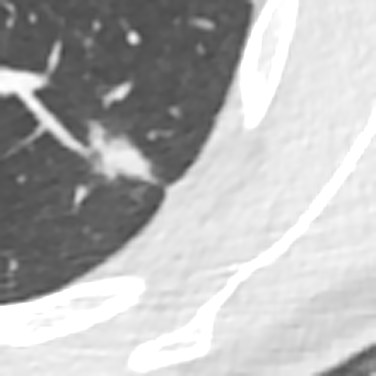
CT of the lungs, four magnified axial slices from top to bottom, lung window settings.
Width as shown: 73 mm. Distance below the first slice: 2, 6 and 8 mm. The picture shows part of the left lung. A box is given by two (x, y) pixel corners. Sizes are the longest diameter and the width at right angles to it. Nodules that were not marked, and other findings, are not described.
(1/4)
This slice shows a solid lung nodule of about 8 by 6 mm in the left lung. This slice passes near its upper edge. It lies within (113, 147)-(149, 180).
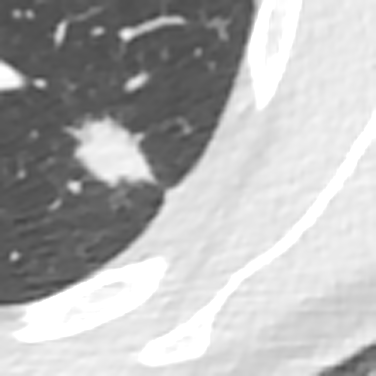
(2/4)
This slice shows a solid lung nodule of about 18 by 13 mm in the left lung, subpleural. Location on the image: (75, 120)-(163, 180).
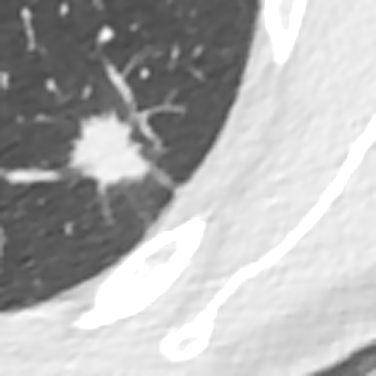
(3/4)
There is a solid lung nodule in the left lung, measuring about 13 by 9 mm. Location on the image: (79, 130)-(143, 177).
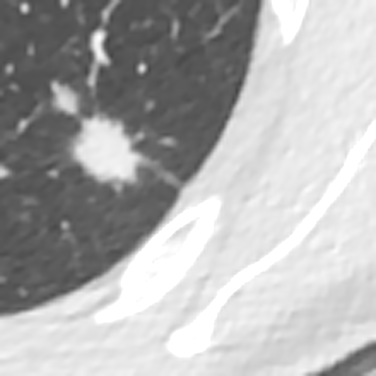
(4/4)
Two nodules are seen on this slice. (1) Lung nodule, 7 by 5 mm, in the left lung, surrounded by aerated lung, within (51, 82)-(78, 111). (2) Solid lung nodule, 15 by 12 mm, in the left lung, peripheral, within (75, 121)-(132, 180).
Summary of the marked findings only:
Multiple pulmonary nodules in the left lung.